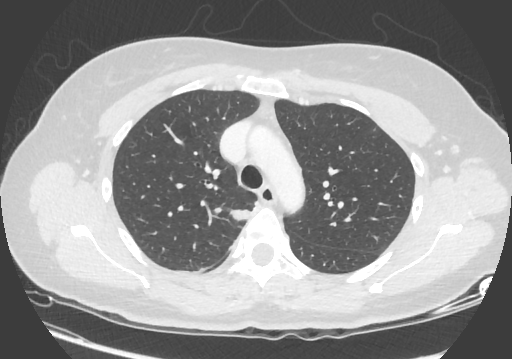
Chest CT, axial slice, lung window (level -600, width 1600 HU).
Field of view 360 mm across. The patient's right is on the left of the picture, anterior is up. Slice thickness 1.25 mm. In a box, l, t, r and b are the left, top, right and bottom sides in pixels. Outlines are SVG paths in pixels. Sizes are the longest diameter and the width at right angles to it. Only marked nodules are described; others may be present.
{"findings": "This slice shows two pulmonary nodules. (1) Nodule, 0.6 x 0.5 cm, in the right lung, away from the chest wall, within l=214, t=208, r=222, b=214. (2) 1.6 x 0.9 cm solid nodule in the right lung, outline M229 211L231 212V215L238 221L246 220L251 214V212L247 210Z.", "impression": "Two pulmonary nodules in the right lung, the largest 1.6 cm on this slice."}